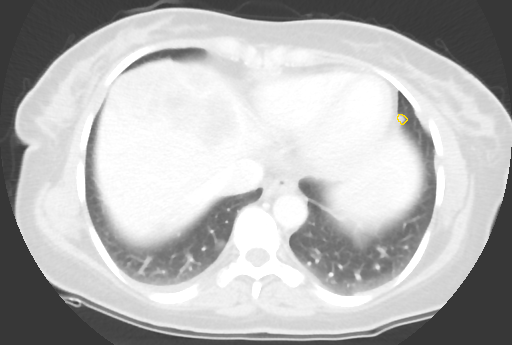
Thoracic CT, contrast-enhanced, transverse slice, lung window settings.
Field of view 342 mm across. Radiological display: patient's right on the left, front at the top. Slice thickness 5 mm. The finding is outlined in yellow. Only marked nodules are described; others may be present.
- Findings: Nodule in the left basal lung, anterior, about 6 mm.